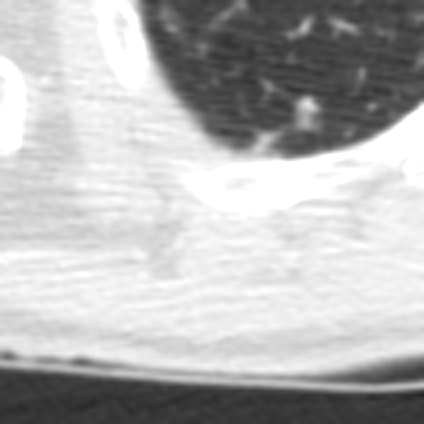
Thoracic CT, transverse slice, magnified, lung window (level -550, width 1400 HU).
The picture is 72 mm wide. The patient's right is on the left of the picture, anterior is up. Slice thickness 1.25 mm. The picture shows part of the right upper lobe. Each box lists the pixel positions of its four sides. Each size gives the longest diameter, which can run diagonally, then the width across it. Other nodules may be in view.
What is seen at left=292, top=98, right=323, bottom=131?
Nodule in the right upper lobe, about 6 mm.